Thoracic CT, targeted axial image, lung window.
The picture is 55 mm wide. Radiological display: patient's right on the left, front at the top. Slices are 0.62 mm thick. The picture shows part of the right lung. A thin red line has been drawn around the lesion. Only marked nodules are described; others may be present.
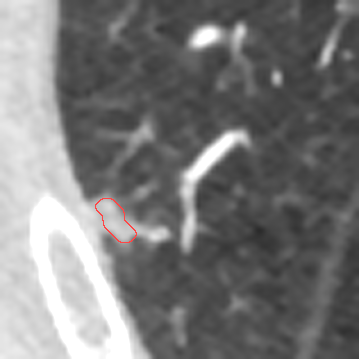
Description: There is a solid pulmonary nodule in the right lung, measuring about 7 x 3 mm.